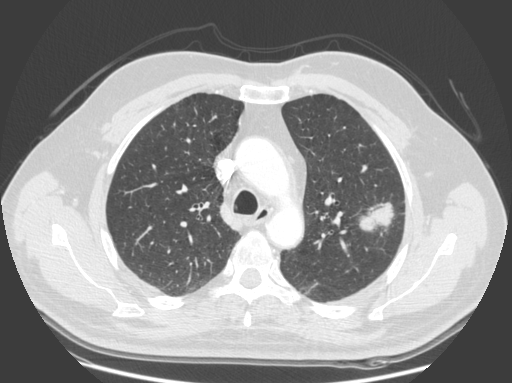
Thoracic CT with intravenous contrast, axial slice through the upper lungs, lung window.
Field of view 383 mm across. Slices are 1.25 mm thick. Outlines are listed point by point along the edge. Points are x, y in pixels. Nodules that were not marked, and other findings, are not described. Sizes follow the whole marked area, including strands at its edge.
{"findings": "Solid mass in the left upper lung, about 2.7 x 1.3 cm. This slice passes near its lower edge.", "position": "390,205 387,203 384,208 373,212 370,217 362,221 361,225 370,229 374,224 374,218 377,222 384,224 389,222 388,218 392,215."}